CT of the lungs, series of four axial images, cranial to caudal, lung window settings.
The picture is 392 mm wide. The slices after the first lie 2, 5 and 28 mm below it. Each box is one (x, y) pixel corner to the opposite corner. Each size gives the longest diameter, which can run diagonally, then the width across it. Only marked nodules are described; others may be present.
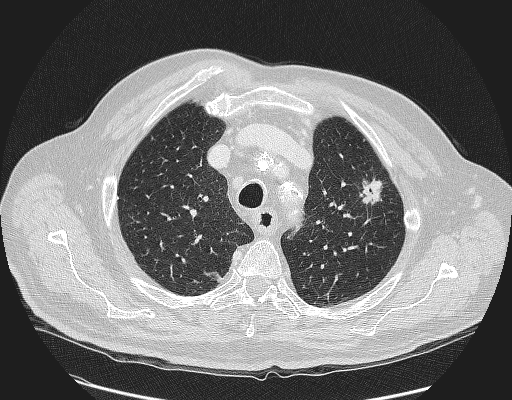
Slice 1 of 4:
Solid nodule in the left lung, close to the pleura, about 2.2 x 2.1 cm. Position: (360, 178) to (383, 204).
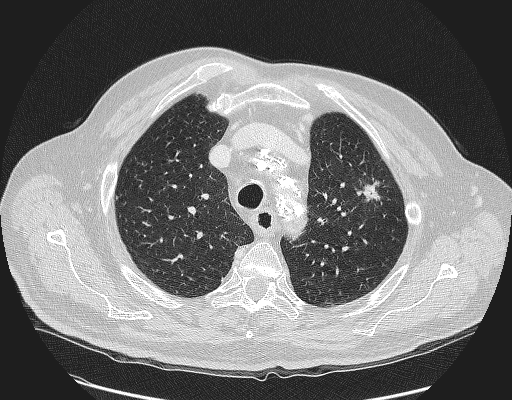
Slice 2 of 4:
A solid nodule is seen in the left lung; it measures about 1.9 x 1.7 cm on this slice. Position: (362, 180) to (381, 202).
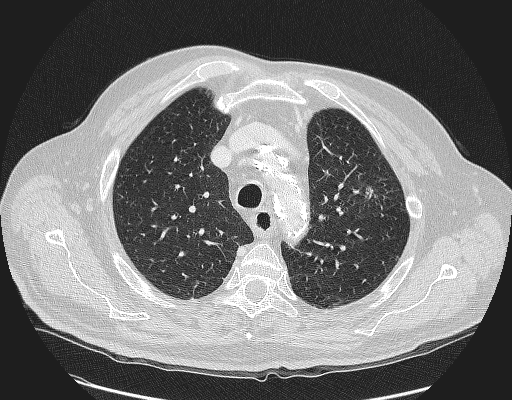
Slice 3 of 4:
There is a solid nodule in the left lung, measuring about 1.0 x 0.7 cm. It lies within (366, 186) to (374, 198).
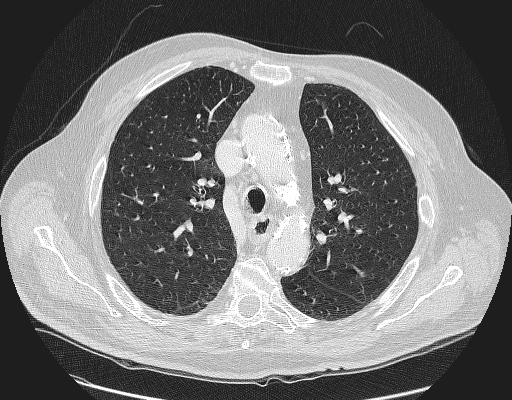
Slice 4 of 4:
No marked nodule on this slice.
IMPRESSION: Solid nodule in the left lung, up to 2.2 cm on these images.